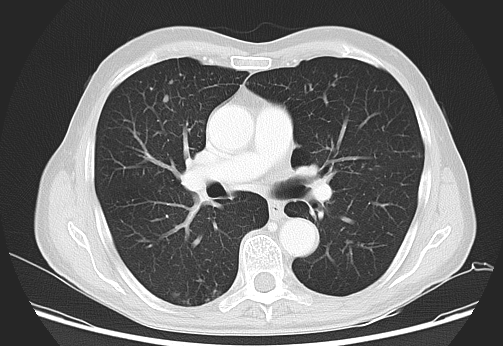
Thoracic CT, contrast-enhanced, seven axial slices from top to bottom, lung window.
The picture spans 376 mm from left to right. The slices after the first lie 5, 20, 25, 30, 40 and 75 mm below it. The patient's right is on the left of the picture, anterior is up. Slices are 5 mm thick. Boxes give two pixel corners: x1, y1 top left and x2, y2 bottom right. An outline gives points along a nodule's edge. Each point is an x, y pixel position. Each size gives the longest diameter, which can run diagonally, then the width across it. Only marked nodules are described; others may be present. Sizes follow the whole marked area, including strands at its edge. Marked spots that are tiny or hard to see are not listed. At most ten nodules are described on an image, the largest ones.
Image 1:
There are six pulmonary nodules on this slice. (1) Pulmonary nodule, 7 by 4 mm, in the mid zone of the right lung, anteriorly, away from the chest wall, at (166, 98). (2) 4 mm pulmonary nodule in the right mid lung, anteriorly, away from the chest wall, at (172, 82). (3) 4 mm pulmonary nodule in the right mid zone, posteriorly, at (207, 299). (4) 4 mm pulmonary nodule in the right mid lung, posteriorly, at (214, 292). (5) 4 mm pulmonary nodule in the mid zone of the left lung, anterior, surrounded by aerated lung, at (333, 84). (6) 4 mm pulmonary nodule in the left mid lung, anterior, at (336, 75).
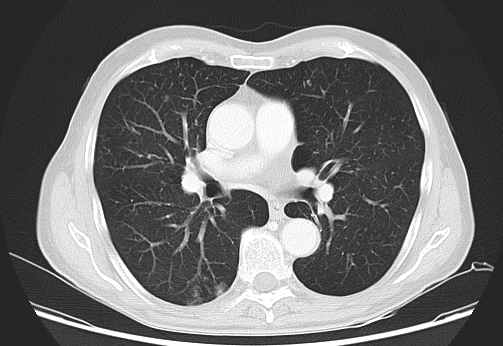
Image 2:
There are three pulmonary nodules on this slice. (1) 5 mm pulmonary nodule in the right mid zone, anteriorly, at (166, 97). (2) Pulmonary nodule, 13 by 9 mm, in the mid zone of the right lung, posterior, in contact with the chest wall pleura, within x1=192 y1=288 x2=202 y2=304. (3) 12 by 10 mm pulmonary nodule in the right mid zone, posteriorly, against the mediastinum or hilum, within x1=213 y1=282 x2=227 y2=296.
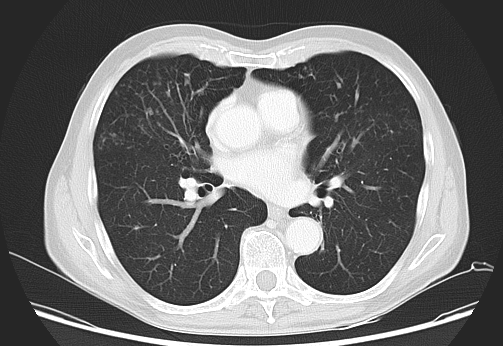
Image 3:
At least six nodules are seen on this slice. (1) 4 mm pulmonary nodule in the right mid zone, at (114, 135). (2) Pulmonary nodule, 8 by 5 mm, in the right mid lung, anterior, surrounded by aerated lung, within x1=147 y1=106 x2=153 y2=116. (3) Pulmonary nodule, 3 mm, in the right mid lung, anteriorly, away from the chest wall, at (157, 111). (4) Pulmonary nodule, 4 mm, in the right mid zone, anteriorly, surrounded by aerated lung, at (158, 123). (5) 3 mm pulmonary nodule in the right mid lung, anterior, away from the chest wall, at (160, 115). (6) Pulmonary nodule, 6 mm, in the mid zone of the right lung, anterior, within x1=184 y1=77 x2=190 y2=84.
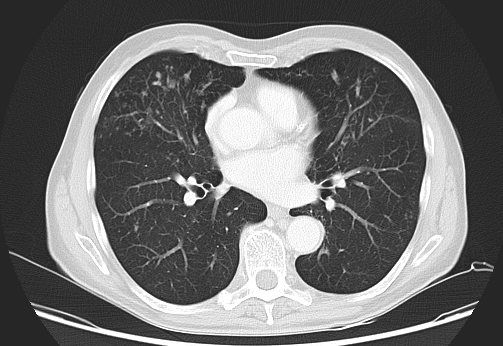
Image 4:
At least ten nodules are seen on this slice. (1) 3 mm pulmonary nodule in the right lung, anteriorly, at (117, 94). (2) Pulmonary nodule, 4 mm, in the right mid zone, at (117, 128). (3) Pulmonary nodule, 6 by 4 mm, in the right mid lung, anterior, at (125, 104). (4) Pulmonary nodule, 3 mm, in the right mid lung, away from the chest wall, at (134, 130). (5) Pulmonary nodule, 5 mm, in the right mid zone, away from the chest wall, at (136, 228). (6) Pulmonary nodule, 5 by 3 mm, in the right mid zone, anterior, away from the chest wall, within x1=142 y1=90 x2=148 y2=94. (7) 18 by 12 mm irregular nodule or cluster of touching nodules in the right mid lung, anterior, outline 156,73 160,79 156,80 158,85 161,85 164,89 167,87 174,88 176,80 171,80 168,84 163,85 160,80 161,72. (8) Pulmonary nodule, 3 mm, in the right mid zone, anterior, at (167, 67). (9) 3 mm pulmonary nodule in the right mid zone, anteriorly, at (171, 67). (10) Pulmonary nodule, 8 by 5 mm, in the right mid lung, anteriorly, within x1=183 y1=71 x2=191 y2=79.
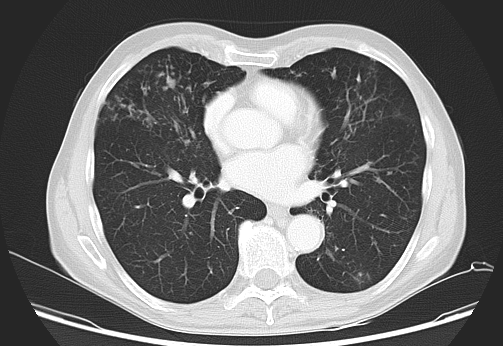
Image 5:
This slice shows at least 12 nodules. (1) 6 by 4 mm pulmonary nodule in the right lung, anterior, peripheral, at (118, 99). (2) 4 mm pulmonary nodule in the mid zone of the right lung, anteriorly, at (145, 93). (3) 13 by 8 mm irregular nodule or cluster of touching nodules in the right lung, anteriorly, surrounded by aerated lung, within x1=144 y1=111 x2=154 y2=128. (4) 5 mm pulmonary nodule in the right mid zone, anterior, at (164, 88). (5) 12 by 7 mm pulmonary nodule in the mid zone of the right lung, anterior, within x1=167 y1=75 x2=175 y2=89. (6) 4 mm pulmonary nodule in the right mid zone, anteriorly, at (172, 66). (7) 4 mm pulmonary nodule in the right lung, anteriorly, away from the chest wall, at (172, 73). (8) 5 by 3 mm pulmonary nodule in the left lung, posteriorly, at (360, 274). (9) 4 mm pulmonary nodule in the left mid lung, away from the chest wall, at (379, 180). (10) 5 mm pulmonary nodule in the left mid zone, surrounded by aerated lung, within x1=387 y1=172 x2=393 y2=176.
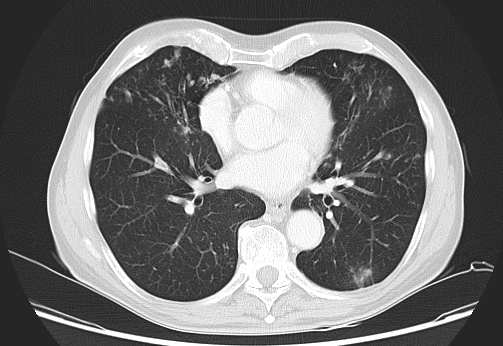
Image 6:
At least 12 nodules are seen on this slice. (1) Pulmonary nodule, 4 mm, in the right lung, anterior, close to the pleura, at (111, 98). (2) 10 by 7 mm pulmonary nodule in the right lung, anteriorly, close to the pleura, within x1=123 y1=90 x2=131 y2=101. (3) 7 by 4 mm cluster of touching nodules or irregular nodule in the right lung, anteriorly, away from the chest wall, at (163, 77). (4) Cluster of touching nodules or irregular nodule, 19 by 8 mm, in the right lung, anterior, within x1=163 y1=48 x2=181 y2=67. (5) 7 mm pulmonary nodule in the right lung, within x1=183 y1=126 x2=190 y2=134. (6) 10 by 5 mm cluster of touching nodules or irregular nodule in the right lung, anterior, away from the chest wall, within x1=187 y1=73 x2=195 y2=84. (7) 18 by 7 mm cluster of touching nodules or irregular nodule, anteriorly, within x1=199 y1=74 x2=223 y2=82. (8) 18 by 12 mm pulmonary nodule in the left lung, posterior, within x1=353 y1=267 x2=373 y2=286. (9) 3 mm pulmonary nodule in the left lung, at (406, 161). (10) 3 mm pulmonary nodule in the left lung, subpleural, at (417, 155).
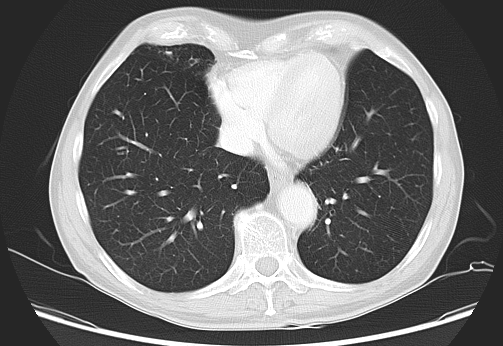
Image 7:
At least two nodules are seen on this slice. (1) Lesion, 6 by 3 mm, in the right lung, anterior, within x1=164 y1=51 x2=172 y2=54. (2) Cluster of touching nodules or irregular nodule, 8 by 6 mm, in the right lung, anterior, within x1=189 y1=57 x2=199 y2=66.
Conclusion: These slices show multiple nodules in both lungs.